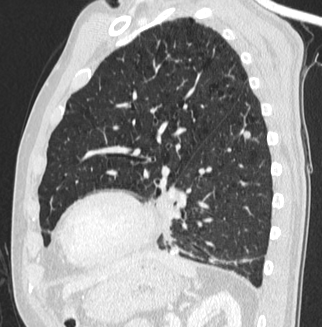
Thoracic CT with intravenous contrast, sagittal reconstruction, lung window settings.
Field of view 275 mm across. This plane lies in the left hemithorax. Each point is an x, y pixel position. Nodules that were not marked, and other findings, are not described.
On this image: Rounded solid pulmonary nodule in the left lung, posteriorly, about 0.7 x 0.7 cm. Position: (247, 134).
IMPRESSION: Solid pulmonary nodule in the left lung, 0.7 cm in average diameter.